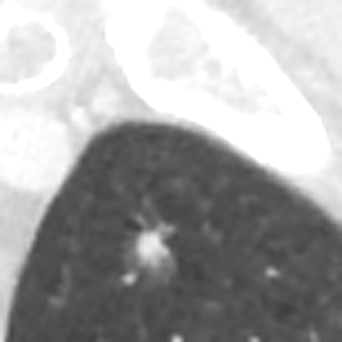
CT of the chest, enlarged axial image, lung window (level -600, width 1500 HU).
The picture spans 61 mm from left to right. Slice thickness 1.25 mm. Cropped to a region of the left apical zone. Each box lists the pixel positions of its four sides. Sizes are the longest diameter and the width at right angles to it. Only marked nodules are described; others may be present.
{"findings": "A solid nodule is seen in the left apical lung; it measures about 6 by 4 mm on this slice. This slice passes near its upper edge.", "position": "left=138, top=235, right=159, bottom=261."}